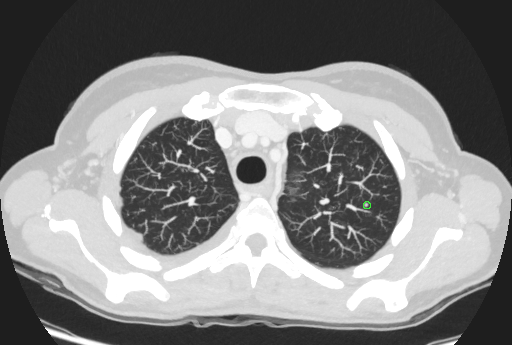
Thoracic CT, contrast-enhanced, axial maximum intensity projection, 8 mm slab, lung window (level -450, width 1500 HU).
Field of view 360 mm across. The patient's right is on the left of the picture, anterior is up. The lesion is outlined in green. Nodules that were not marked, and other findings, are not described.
- Findings: This projection shows a pulmonary nodule of about 4 mm in the left upper zone.
- Impression: Left upper zone: pulmonary nodule, mean diameter 4 mm.